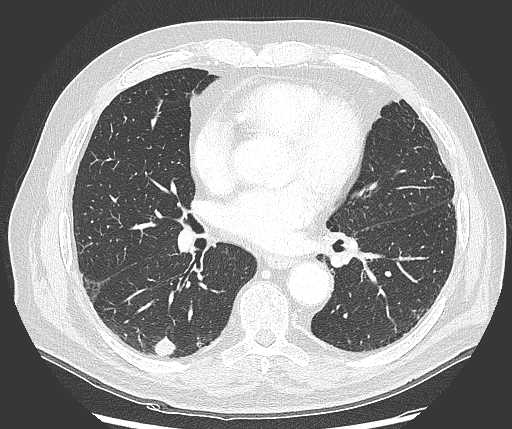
Thoracic CT, contrast-enhanced, transverse slice, lung window.
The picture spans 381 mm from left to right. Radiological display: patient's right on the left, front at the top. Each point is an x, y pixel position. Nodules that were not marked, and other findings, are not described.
Solid nodule in the right mid lung, posterior, against the costal pleura, about 16 x 14 mm. It is dense throughout, with no ground-glass part. Location on the image: (165, 348).